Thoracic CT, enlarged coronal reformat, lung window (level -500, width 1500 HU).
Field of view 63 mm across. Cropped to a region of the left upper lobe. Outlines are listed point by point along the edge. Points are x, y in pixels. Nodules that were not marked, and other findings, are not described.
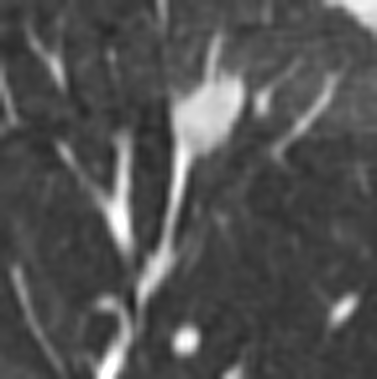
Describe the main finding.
This plane shows a solid lung nodule of about 14 by 11 mm in the left upper lobe.
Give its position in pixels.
Its edge follows 238,79 209,84 180,103 179,116 192,149 228,147 247,99.